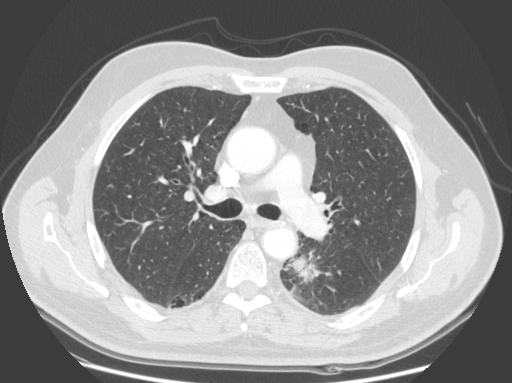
Thoracic CT with intravenous contrast, transverse slice, lung window settings.
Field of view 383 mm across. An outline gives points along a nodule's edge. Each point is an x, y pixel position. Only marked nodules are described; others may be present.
Description: Solid mass in the left mid lung, posterior, about 2.1 x 1.6 cm. This slice passes near its upper edge. Outline: 297,260 294,263 293,268 296,272 302,272 300,276 302,276 305,281 311,281 314,274 318,276 318,272 313,264 308,266 305,258.